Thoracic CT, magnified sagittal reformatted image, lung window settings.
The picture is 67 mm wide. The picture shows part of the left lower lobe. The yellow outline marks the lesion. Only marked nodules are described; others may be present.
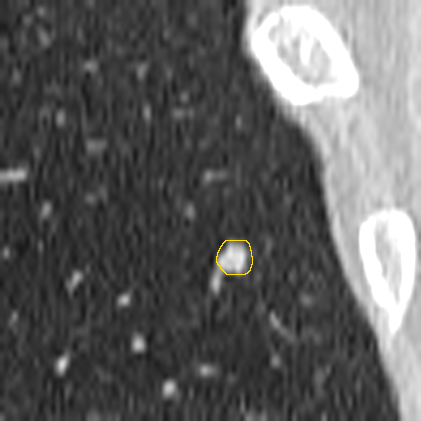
Description: Solid nodule in the left lower lobe, about 6 mm.